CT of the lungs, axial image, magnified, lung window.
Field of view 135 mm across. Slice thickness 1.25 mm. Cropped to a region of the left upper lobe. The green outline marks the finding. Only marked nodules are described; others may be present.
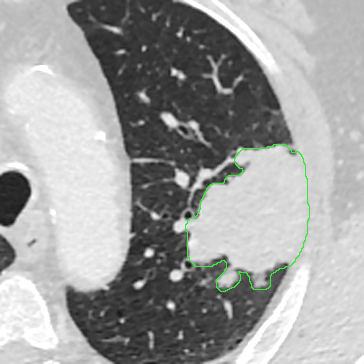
Solid mass in the left upper lobe, abutting the pleura, about 5.8 x 4.2 cm. It is of uniform soft-tissue density and hides the vessels within it.